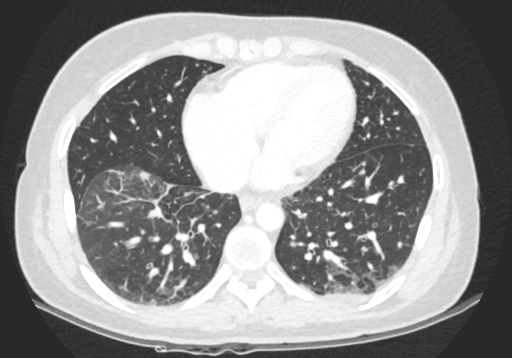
Thoracic CT, contrast-enhanced, seven axial slices from top to bottom, lung window.
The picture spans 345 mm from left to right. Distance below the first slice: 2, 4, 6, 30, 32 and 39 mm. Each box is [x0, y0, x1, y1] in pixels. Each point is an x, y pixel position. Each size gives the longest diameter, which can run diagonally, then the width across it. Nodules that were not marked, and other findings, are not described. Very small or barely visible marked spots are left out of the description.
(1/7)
This slice shows at least five nodules. (1) Nodule, 8 mm, in the right lower lung, surrounded by aerated lung, within [140, 171, 150, 180]. (2) Nodule, 4 mm, in the lower zone of the right lung, at (216, 212). (3) Nodule, 5 mm, in the lower zone of the left lung, posteriorly, within [291, 242, 297, 246]. (4) Nodule, 3 mm, in the left lower lung, posteriorly, subpleural, at (303, 278). (5) Nodule, 5 mm, in the left lower lung, posterior, peripheral, at (400, 244).
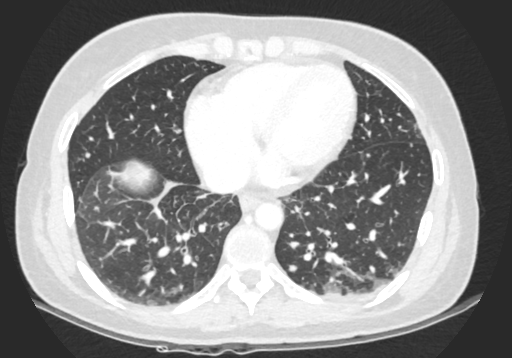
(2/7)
Six nodules are seen on this slice. (1) 4 mm nodule in the right basal zone, at (88, 155). (2) Nodule, 3 mm, in the basal zone of the right lung, away from the chest wall, at (121, 232). (3) 6 mm nodule in the left lower lung, posterior, within [289, 265, 297, 272]. (4) 7 by 5 mm nodule in the lower zone of the left lung, posteriorly, surrounded by aerated lung, within [290, 242, 300, 249]. (5) Nodule, 4 mm, in the left lower lung, at (368, 155). (6) 4 mm nodule in the lower zone of the left lung, posterior, at (399, 244).
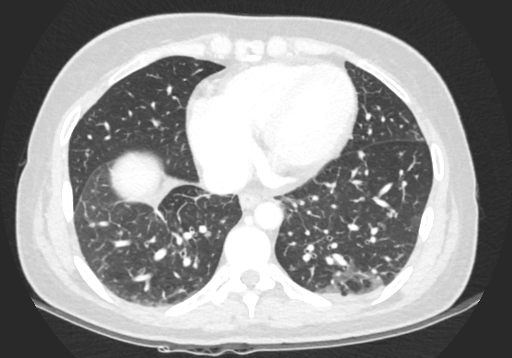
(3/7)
There are six pulmonary nodules on this slice. (1) Nodule, 5 by 3 mm, in the right basal lung, within [89, 224, 95, 227]. (2) 5 mm nodule in the basal zone of the right lung, posteriorly, surrounded by aerated lung, within [205, 232, 211, 237]. (3) 4 mm nodule in the left basal lung, posterior, at (290, 234). (4) Nodule, 5 mm, in the left lower zone, posterior, within [289, 265, 296, 270]. (5) 4 mm nodule in the lower zone of the left lung, at (352, 137). (6) 7 by 5 mm nodule in the left lower lung, away from the chest wall, within [358, 150, 366, 160].
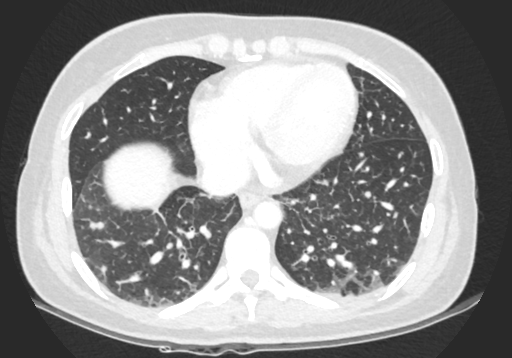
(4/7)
There are five pulmonary nodules on this slice. (1) 10 by 8 mm nodule in the right basal lung, close to the pleura, within [90, 221, 104, 231]. (2) Nodule, 5 mm, in the basal zone of the right lung, posteriorly, peripheral, within [101, 266, 108, 272]. (3) 6 mm nodule in the right basal zone, posteriorly, surrounded by aerated lung, within [165, 242, 173, 249]. (4) Nodule, 4 mm, in the left basal lung, posterior, at (289, 232). (5) 4 mm nodule in the left lower zone, at (362, 155).
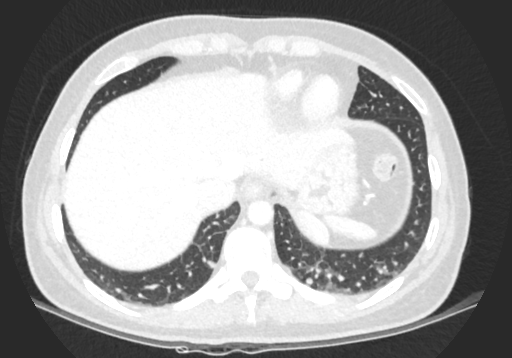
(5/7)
Two nodules are seen on this slice. (1) Nodule, 6 by 4 mm, in the right basal lung, posterior, within [208, 261, 217, 268]. (2) 6 mm nodule in the basal zone of the left lung, posteriorly, within [306, 277, 312, 285].
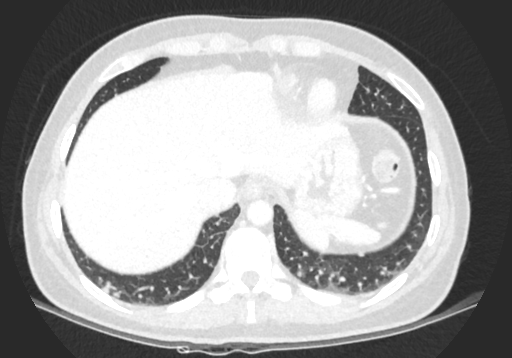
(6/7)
Two nodules are seen on this slice. (1) Nodule, 5 mm, in the right basal zone, posterior, abutting the pleura, within [102, 288, 108, 293]. (2) Nodule, 5 by 3 mm, in the right basal zone, posterior, within [113, 293, 119, 297].
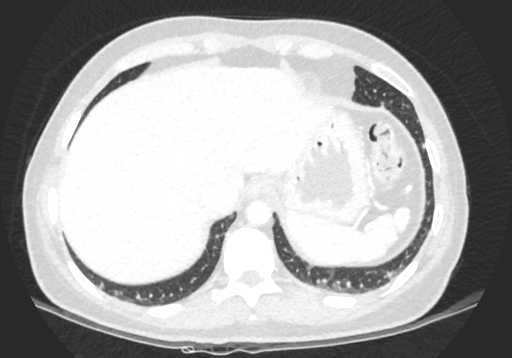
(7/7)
A nodule is seen in the basal zone of the left lung, in contact with the chest wall pleura; it measures about 3 mm on this slice. It lies at (424, 146).
Summary: Multiple pulmonary nodules in both lungs.